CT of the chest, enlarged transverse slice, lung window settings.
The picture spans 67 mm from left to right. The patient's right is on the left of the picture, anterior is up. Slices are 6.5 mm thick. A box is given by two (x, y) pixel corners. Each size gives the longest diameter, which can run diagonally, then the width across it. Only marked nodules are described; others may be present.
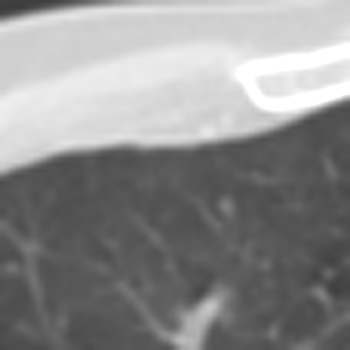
Findings: Nodule in the lung, about 3 mm. Its bounding box is (221, 199)-(238, 214).